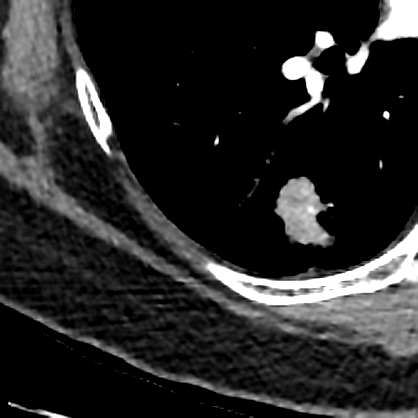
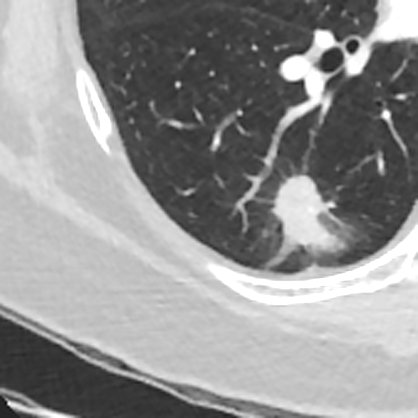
Chest CT, enlarged axial image, mediastinal window, then lung window.
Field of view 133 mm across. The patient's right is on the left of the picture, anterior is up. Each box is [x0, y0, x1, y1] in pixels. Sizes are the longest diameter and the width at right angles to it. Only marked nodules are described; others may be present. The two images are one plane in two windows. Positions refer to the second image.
On this image: This slice shows a solid nodule of about 2.6 x 1.7 cm in the lung, subpleural. It is of soft-tissue attenuation, about 60 HU. Location on the image: [275, 176, 335, 246].
Impression: Solid nodule in the lung, 2.6 cm.